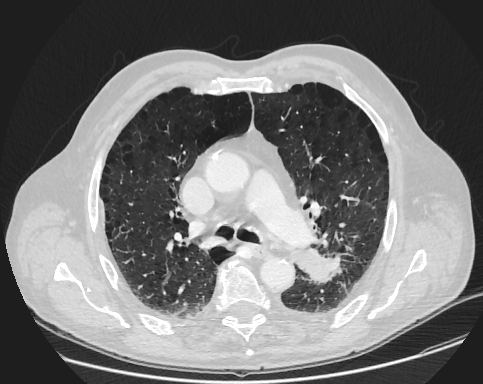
CT of the chest, transverse slice through the mid lungs, lung window (level -450, width 1500 HU).
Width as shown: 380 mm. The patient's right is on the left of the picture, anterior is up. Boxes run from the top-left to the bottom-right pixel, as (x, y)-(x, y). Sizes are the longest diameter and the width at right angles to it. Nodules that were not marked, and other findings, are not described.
On this image: This slice shows a solid lung mass of about 4.3 x 2.8 cm in the left mid lung, posterior, against the mediastinum or hilum. Location on the image: (292, 249)-(342, 283).
IMPRESSION: Solid lung mass in the left mid lung, 4.3 cm. A lung mass over 3 cm is treated as cancer until proven otherwise and usually needs PET/CT and tissue sampling.